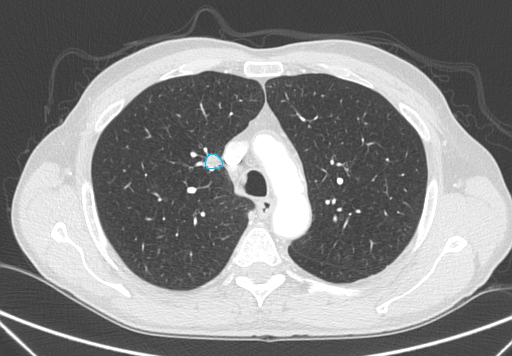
CT of the chest with intravenous contrast, axial slice at the level of the upper lung zones, lung window settings.
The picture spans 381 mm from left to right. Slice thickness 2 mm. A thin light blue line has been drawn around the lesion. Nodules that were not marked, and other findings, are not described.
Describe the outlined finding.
Solid nodule in the right upper lung, against the mediastinum or hilum, about 1.2 x 1.0 cm.
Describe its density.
It is dense throughout, with no ground-glass part.